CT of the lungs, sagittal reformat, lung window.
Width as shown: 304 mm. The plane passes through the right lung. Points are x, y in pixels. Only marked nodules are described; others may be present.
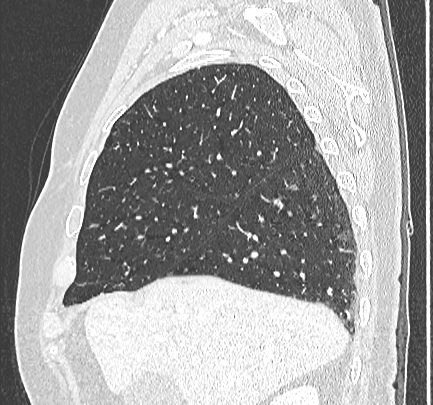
A nodule is seen in the right lung, anteriorly; it measures about 5 by 3 mm on this plane. It lies at (104, 236).